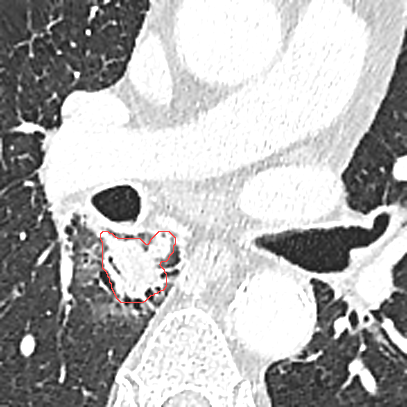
Chest CT, targeted transverse slice, lung window.
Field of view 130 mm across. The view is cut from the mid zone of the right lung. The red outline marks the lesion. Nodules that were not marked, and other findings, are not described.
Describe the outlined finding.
Solid mass in the right mid zone, about 26 by 26 mm.